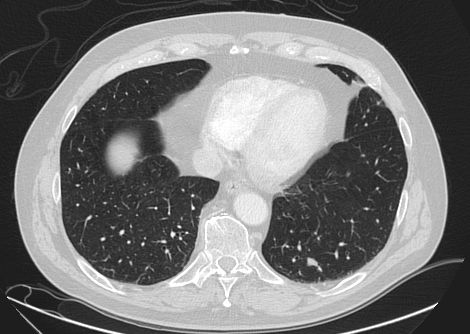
CT of the chest, transverse slice, lung window.
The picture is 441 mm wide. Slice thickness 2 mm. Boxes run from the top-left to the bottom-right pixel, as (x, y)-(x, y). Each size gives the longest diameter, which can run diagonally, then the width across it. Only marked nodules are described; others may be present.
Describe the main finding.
This slice shows a solid lung nodule of about 12 by 10 mm in the basal zone of the left lung, posteriorly.
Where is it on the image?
Position: (308, 258)-(318, 266).